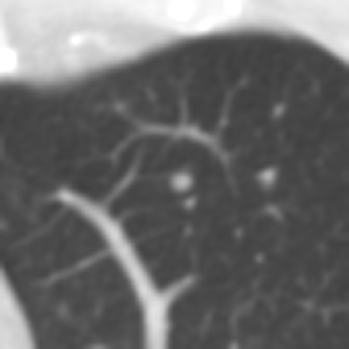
CT of the chest, enlarged axial slice, lung window settings.
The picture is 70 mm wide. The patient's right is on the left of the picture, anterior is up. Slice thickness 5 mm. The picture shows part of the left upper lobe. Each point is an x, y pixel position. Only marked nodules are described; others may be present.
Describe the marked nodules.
There are two pulmonary nodules on this slice. (1) 5 mm nodule in the left upper lobe, at (179, 184). (2) Nodule, 4 mm, in the left lung, surrounded by aerated lung, at (267, 178).